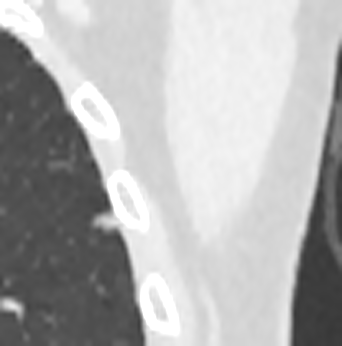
Chest CT, targeted coronal reformat, lung window settings.
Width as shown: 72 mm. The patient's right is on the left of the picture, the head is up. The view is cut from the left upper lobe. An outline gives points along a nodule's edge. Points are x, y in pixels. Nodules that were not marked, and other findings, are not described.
On this image: Pulmonary nodule in the left upper lobe, about 5 mm. Its edge follows 112,209 95,216 96,224 105,232 115,224.